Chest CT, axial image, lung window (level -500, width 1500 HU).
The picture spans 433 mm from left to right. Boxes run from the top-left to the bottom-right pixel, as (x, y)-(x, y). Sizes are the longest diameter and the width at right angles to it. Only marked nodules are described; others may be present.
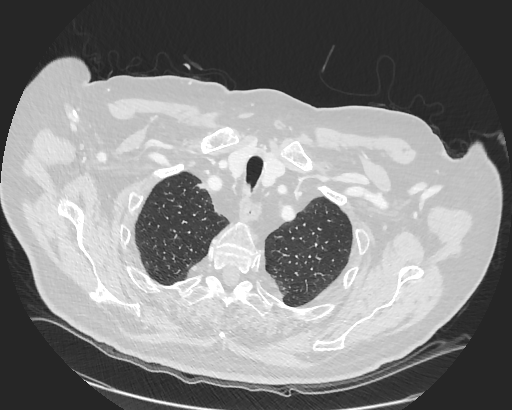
A solid pulmonary nodule is seen in the right upper lobe, anteriorly; it measures about 6 x 3 mm on this slice. Location on the image: (198, 184)-(204, 187).